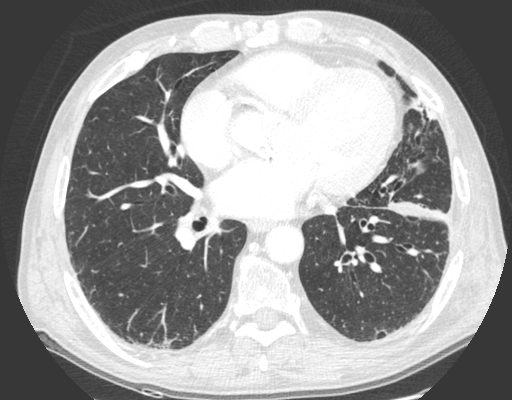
Thoracic CT with intravenous contrast, axial image at the level of the middle lung zones, lung window.
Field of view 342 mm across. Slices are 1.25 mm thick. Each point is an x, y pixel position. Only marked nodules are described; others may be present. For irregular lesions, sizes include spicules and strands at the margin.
{"findings": "There is a solid mass in the left mid zone, measuring about 46 by 26 mm.", "position": "It lies at (403, 208)."}